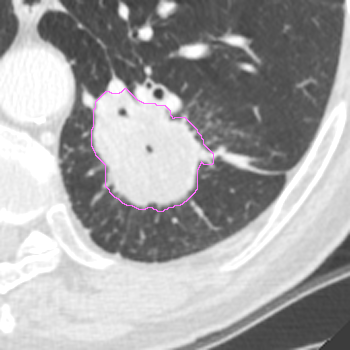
CT of the lungs, magnified transverse slice, lung window (level -600, width 1600 HU).
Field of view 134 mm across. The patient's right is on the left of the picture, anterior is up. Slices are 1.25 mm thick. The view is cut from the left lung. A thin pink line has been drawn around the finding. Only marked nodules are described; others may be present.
- Findings: A lung mass is seen in the left lung; it measures about 51 x 40 mm on this slice.